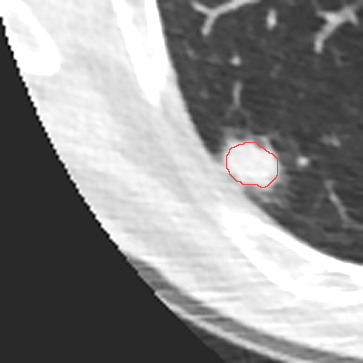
Chest CT, targeted transverse slice, lung window.
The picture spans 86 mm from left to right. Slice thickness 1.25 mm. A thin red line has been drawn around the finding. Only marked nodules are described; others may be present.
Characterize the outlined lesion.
Solid nodule in the lung, about 12 by 10 mm.